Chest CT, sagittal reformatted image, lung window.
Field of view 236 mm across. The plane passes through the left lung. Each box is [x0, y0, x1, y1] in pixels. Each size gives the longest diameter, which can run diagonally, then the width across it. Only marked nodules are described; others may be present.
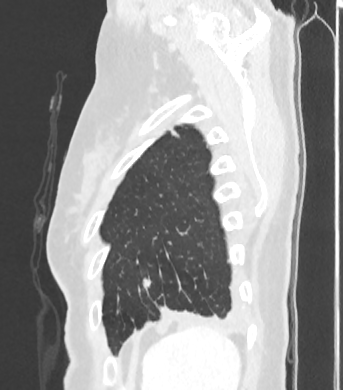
- Findings: There are two pulmonary nodules on this plane. (1) Solid nodule, 7 mm, in the left basal zone, within [143, 278, 150, 287]. (2) 9 by 4 mm nodule in the upper zone of the left lung, within [171, 129, 180, 137].